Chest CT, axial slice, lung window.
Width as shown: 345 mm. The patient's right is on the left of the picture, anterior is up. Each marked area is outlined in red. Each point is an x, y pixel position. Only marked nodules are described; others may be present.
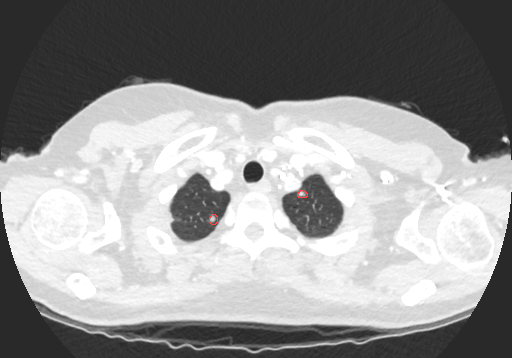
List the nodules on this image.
There are two pulmonary nodules on this slice. (1) 6 mm nodule in the right upper lung, at (213, 219). (2) 6 x 4 mm nodule in the left upper lung, against the mediastinum or hilum, at (302, 194).